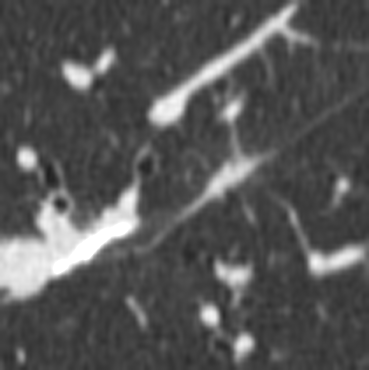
CT of the lungs, targeted sagittal reformatted image, lung window.
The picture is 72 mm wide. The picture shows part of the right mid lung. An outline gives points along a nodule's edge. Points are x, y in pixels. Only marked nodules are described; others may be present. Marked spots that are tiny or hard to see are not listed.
Findings: Solid lung nodule in the mid zone of the right lung, about 12 x 6 mm. Its edge follows 256,162 223,160 207,197 219,199 234,184 244,183.
Impression: Right mid lung: solid lung nodule, 12 mm.